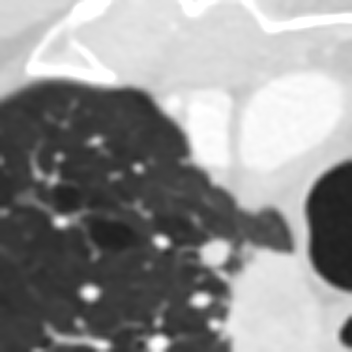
Chest CT, enlarged axial slice, lung window settings.
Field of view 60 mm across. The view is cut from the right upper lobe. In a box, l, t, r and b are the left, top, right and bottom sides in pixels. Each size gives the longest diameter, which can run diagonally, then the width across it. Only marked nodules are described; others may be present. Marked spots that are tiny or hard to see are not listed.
This slice shows a nodule of about 5 x 3 mm in the right upper lobe. Location on the image: l=206, t=247, r=233, b=265.